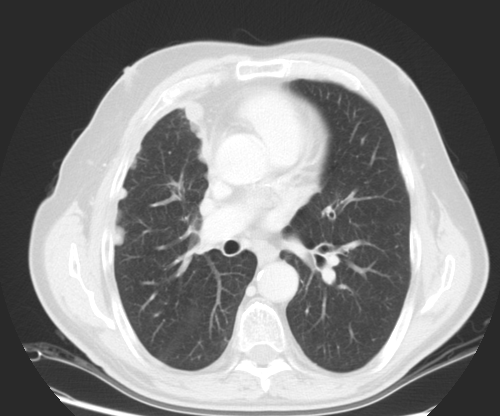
Chest CT with intravenous contrast, transverse slice, lung window settings.
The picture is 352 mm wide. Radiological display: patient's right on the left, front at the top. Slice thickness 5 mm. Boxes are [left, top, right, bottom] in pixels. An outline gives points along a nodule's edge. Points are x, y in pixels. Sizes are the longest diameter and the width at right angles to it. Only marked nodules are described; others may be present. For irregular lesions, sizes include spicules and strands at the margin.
Description: This slice shows at least two lesions. (1) 9 x 4 mm lung nodule in the right mid lung, abutting the pleura, within [119, 189, 127, 200]. (2) 57 x 15 mm elongated, band-like lesion in the right lung, anterior, outline 184,104 180,107 185,112 187,117 189,131 200,142 197,158 206,165 204,177 207,180 209,180 209,146 206,136 203,110 199,103.
Conclusion: Multiple pulmonary lesions in the right lung, up to 57 mm here.